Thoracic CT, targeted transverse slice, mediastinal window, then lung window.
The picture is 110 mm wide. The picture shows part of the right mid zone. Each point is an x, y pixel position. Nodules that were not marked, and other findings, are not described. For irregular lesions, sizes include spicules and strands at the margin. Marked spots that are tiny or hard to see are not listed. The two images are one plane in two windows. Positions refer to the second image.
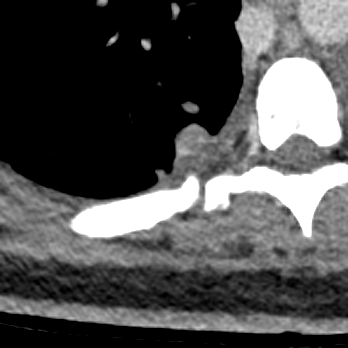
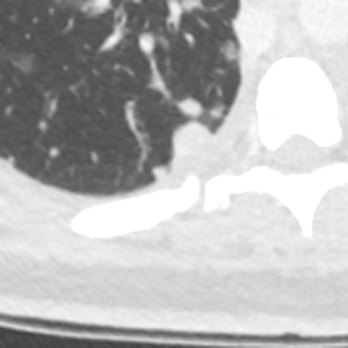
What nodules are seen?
This slice shows at least four nodules. (1) Nodule, 3 mm, in the right lung, at (44, 126). (2) Nodule, 5 mm, in the right lung, subpleural, at (54, 154). (3) Irregular nodule or cluster of touching nodules, 28 x 16 mm, in the right mid lung, at (189, 139). (4) 7 x 5 mm nodule in the right lung, at (231, 52).